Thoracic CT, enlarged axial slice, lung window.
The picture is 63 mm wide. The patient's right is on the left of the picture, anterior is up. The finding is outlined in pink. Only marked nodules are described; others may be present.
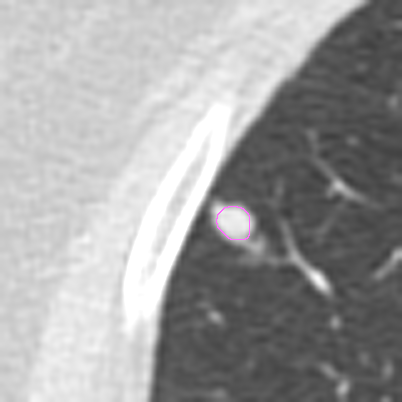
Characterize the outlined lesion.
There is a nodule in the lung, measuring about 5 mm.